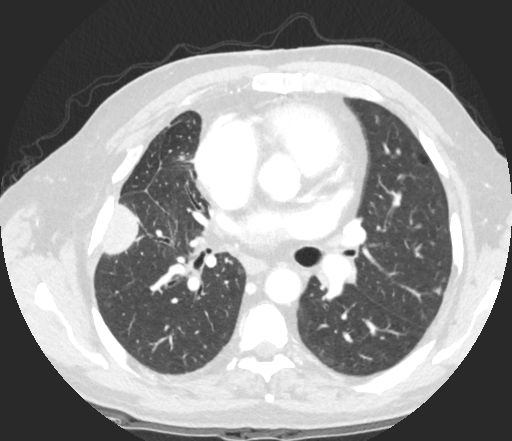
Thoracic CT with intravenous contrast, four axial slices from top to bottom, lung window (level -550, width 1400 HU).
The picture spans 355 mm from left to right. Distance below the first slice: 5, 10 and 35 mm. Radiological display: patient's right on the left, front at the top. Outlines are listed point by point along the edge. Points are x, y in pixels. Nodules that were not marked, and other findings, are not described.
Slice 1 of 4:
There is an ovoid solid mass in the right mid zone, against the costal pleura, measuring about 3.7 x 2.3 cm. It is dense throughout, with no ground-glass part. Its edge follows 120,203 117,207 116,212 104,237 103,251 109,255 116,255 125,251 136,239 139,231 139,217 131,209.
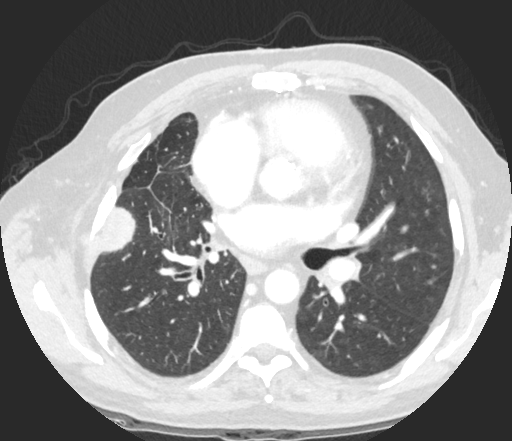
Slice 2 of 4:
Solid mass in the mid zone of the right lung, abutting the pleura, about 3.8 x 2.3 cm. Its edge follows 128,211 116,207 107,217 99,234 95,239 92,247 93,252 107,253 117,251 129,242 134,232 135,222.
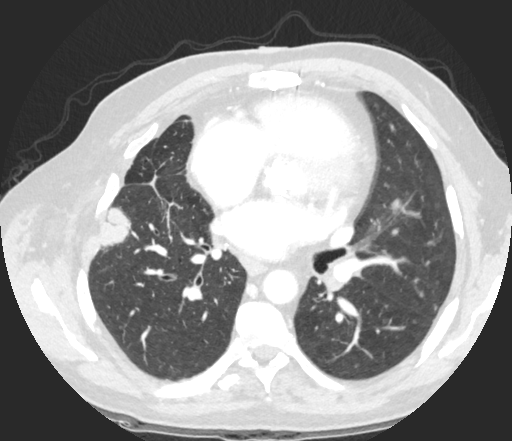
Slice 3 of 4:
Solid mass in the mid zone of the right lung, against the costal pleura, about 4.1 x 2.1 cm. Outline: 120,207 114,206 108,211 106,218 102,223 100,230 94,241 91,258 99,249 118,245 125,240 131,228 131,221 127,214.
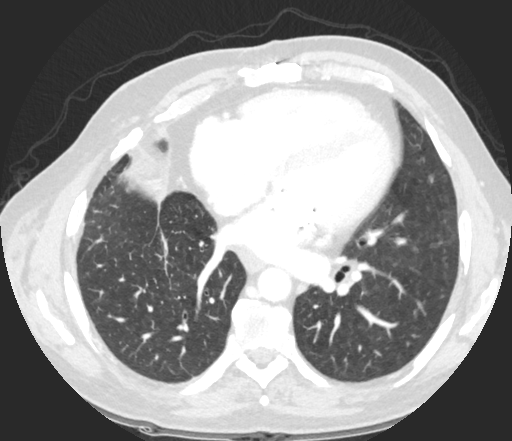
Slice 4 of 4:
No nodule is recorded at this level.
Summary: Solid mass in the right mid lung, up to 4.1 cm on these images.